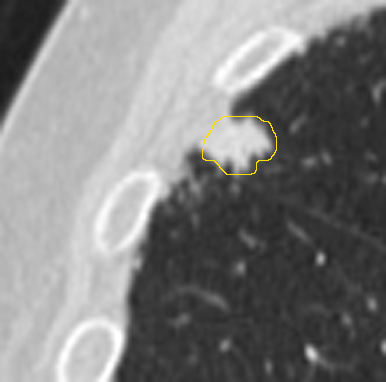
CT of the chest, magnified sagittal reconstruction, lung window (level -450, width 1500 HU).
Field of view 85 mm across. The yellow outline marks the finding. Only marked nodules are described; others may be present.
- Findings: A solid nodule is seen in the lung; it measures about 16 x 13 mm on this plane.
- Appearance: It is dense throughout, with no ground-glass part.
- Impression: 16 mm solid nodule in the lung.